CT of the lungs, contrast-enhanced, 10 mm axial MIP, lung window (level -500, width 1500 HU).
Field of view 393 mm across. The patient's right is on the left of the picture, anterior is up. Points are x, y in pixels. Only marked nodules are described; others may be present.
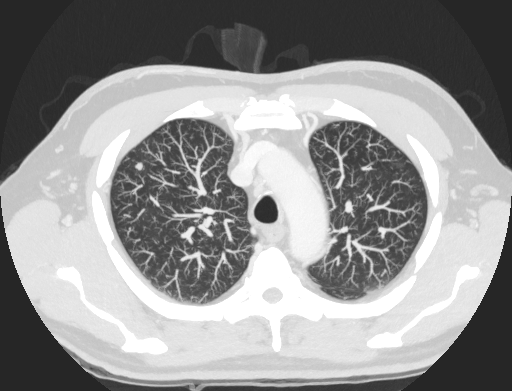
This projection shows a nodule of about 5 mm in the right upper zone, anterior. Position: (139, 166).